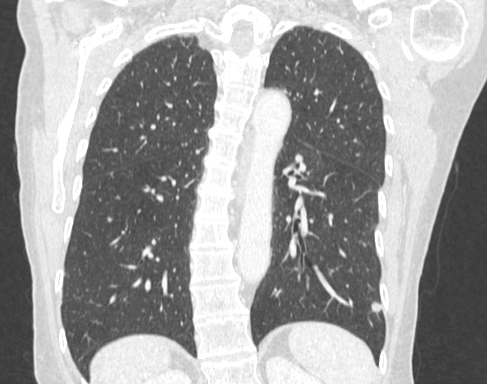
Chest CT, coronal reconstruction, lung window (level -600, width 1600 HU).
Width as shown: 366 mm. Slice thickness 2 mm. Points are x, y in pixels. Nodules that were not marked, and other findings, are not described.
FINDINGS: This plane shows two pulmonary nodules. (1) 4 mm lung nodule in the left lower zone, at (331, 271). (2) 8 mm solid lung nodule in the left lower lobe, at (376, 307).
IMPRESSION: Two pulmonary nodules in the left lung, the largest 8 mm on this plane.